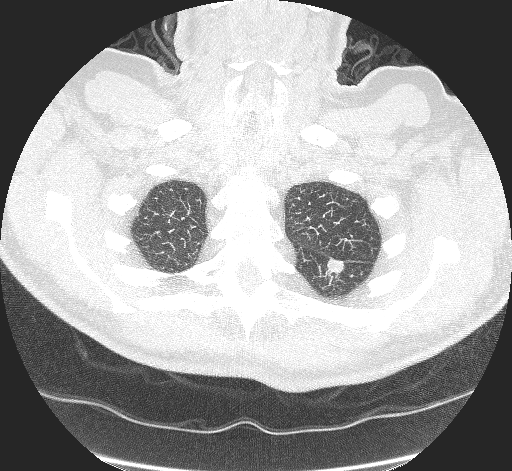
Thoracic CT, axial maximum intensity projection, 9 mm slab, lung window.
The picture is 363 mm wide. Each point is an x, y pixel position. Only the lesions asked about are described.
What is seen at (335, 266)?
Solid nodule in the left lung, about 14 x 13 mm.